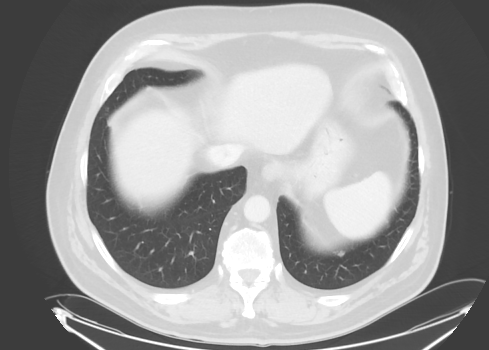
Chest CT with intravenous contrast, axial slice, lung window settings.
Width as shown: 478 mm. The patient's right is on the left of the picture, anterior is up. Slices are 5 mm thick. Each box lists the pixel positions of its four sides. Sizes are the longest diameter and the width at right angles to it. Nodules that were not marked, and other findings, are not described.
This slice shows an oval nodule of about 8 by 6 mm in the basal zone of the left lung, posterior. Its bounding box is left=336, top=252, right=344, bottom=257.